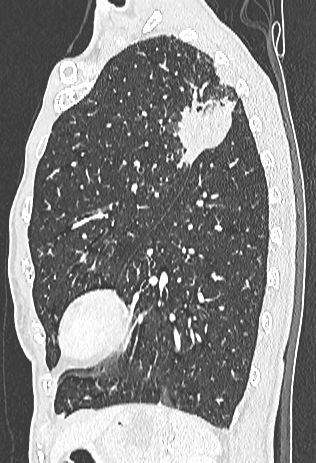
CT of the chest, contrast-enhanced, sagittal reformatted image, lung window (level -600, width 1600 HU).
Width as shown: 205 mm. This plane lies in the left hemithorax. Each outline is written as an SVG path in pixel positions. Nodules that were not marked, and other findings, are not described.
There is a solid mass in the left upper zone, posterior, measuring about 5.5 x 3.4 cm. Its outline runs through M237 98L225 95L185 106L179 130L174 133L181 140L182 161L191 163L206 148L222 142L232 124Z.